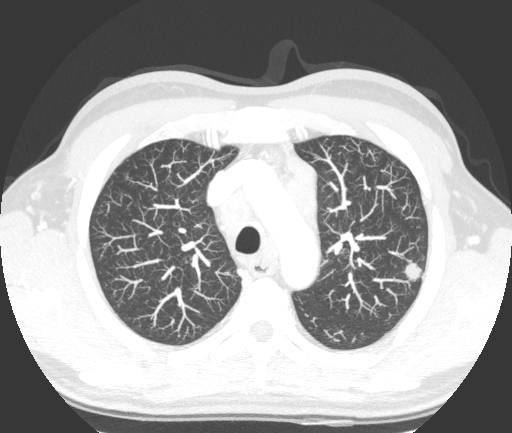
Thoracic CT, contrast-enhanced, axial MIP over 10 mm, lung window.
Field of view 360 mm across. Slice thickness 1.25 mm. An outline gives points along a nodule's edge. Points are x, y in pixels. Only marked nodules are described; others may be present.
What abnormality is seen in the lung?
A solid nodule is seen in the left upper lung; it measures about 14 by 12 mm on this projection.
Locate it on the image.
Outline: (410, 262) (407, 265) (405, 272) (409, 280) (412, 282) (417, 279) (421, 270) (416, 266) (416, 263).